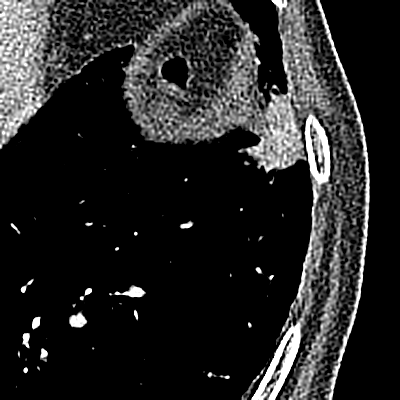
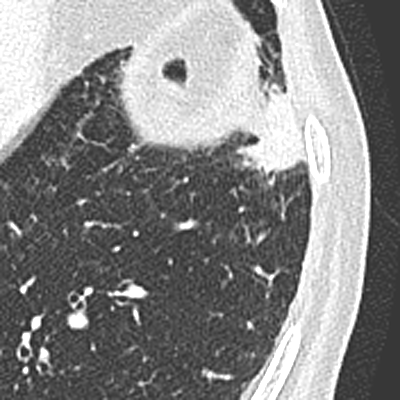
Chest CT, enlarged axial slice, shown in a soft-tissue window and a lung window.
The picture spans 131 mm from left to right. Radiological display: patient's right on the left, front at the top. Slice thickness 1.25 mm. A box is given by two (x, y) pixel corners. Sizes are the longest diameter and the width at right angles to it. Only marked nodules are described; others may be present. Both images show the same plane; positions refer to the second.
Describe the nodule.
Solid nodule in the lung, about 28 by 23 mm.
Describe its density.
It is of uniform soft-tissue density and hides the vessels within it. On the soft-tissue window it remains visible, about 80 HU.
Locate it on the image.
Location on the image: (237, 89)-(306, 172).